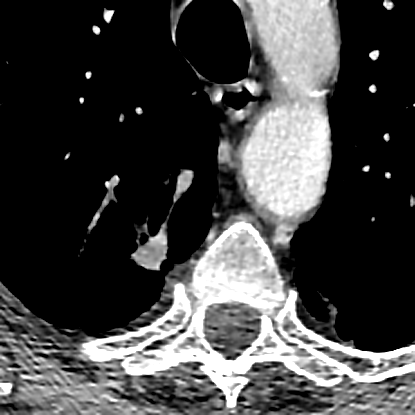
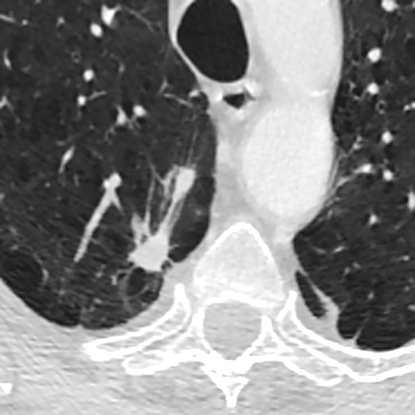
CT of the chest, magnified axial slice, shown in a soft-tissue window and a lung window.
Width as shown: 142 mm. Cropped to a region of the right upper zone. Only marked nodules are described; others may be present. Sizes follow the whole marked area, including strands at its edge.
On this image: This slice shows a cluster of touching nodules or irregular nodule of about 2.1 x 1.8 cm in the right upper zone. It is of uniform soft-tissue density and hides the vessels within it. On the soft-tissue window it remains visible, about 40 HU.